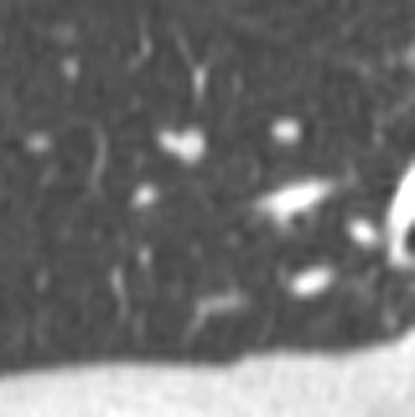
CT of the chest, enlarged coronal reconstruction, lung window (level -600, width 1500 HU).
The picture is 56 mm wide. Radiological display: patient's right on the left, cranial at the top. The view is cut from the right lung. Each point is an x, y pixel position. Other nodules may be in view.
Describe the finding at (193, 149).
Nodule in the right lung, about 5 by 3 mm.